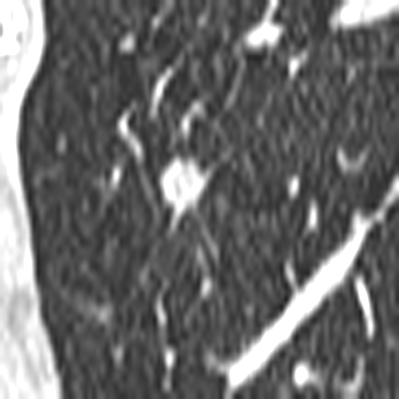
CT of the chest, enlarged sagittal reconstruction, lung window (level -600, width 1500 HU).
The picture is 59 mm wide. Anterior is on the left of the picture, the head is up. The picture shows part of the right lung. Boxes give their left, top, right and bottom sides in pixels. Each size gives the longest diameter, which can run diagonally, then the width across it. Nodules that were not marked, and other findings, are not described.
On this image: This plane shows a solid lung nodule of about 0.7 x 0.7 cm in the right lung. It is of uniform soft-tissue density and hides the vessels within it. Its bounding box is left=165, top=161, right=205, bottom=203.
IMPRESSION: Right lung: solid lung nodule, 0.7 cm.